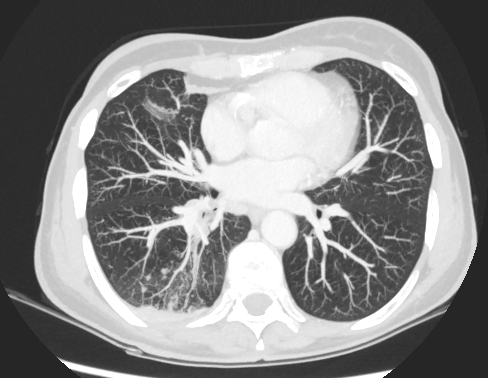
Chest CT, contrast-enhanced, axial maximum intensity projection, 9 mm slab, lung window (level -500, width 1500 HU).
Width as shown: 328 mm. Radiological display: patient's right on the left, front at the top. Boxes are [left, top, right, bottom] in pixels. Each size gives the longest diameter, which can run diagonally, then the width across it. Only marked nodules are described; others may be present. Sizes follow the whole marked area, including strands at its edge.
FINDINGS: There are two pulmonary lesions on this projection. (1) 0.7 x 0.5 cm solid nodule in the right lung, posterior, within [140, 285, 147, 294]. (2) 5.4 x 3.5 cm mass in the mid zone of the right lung, posterior, within [126, 273, 206, 322].
Conclusion: Two pulmonary lesions in the right lung, the largest 5.4 cm on this projection.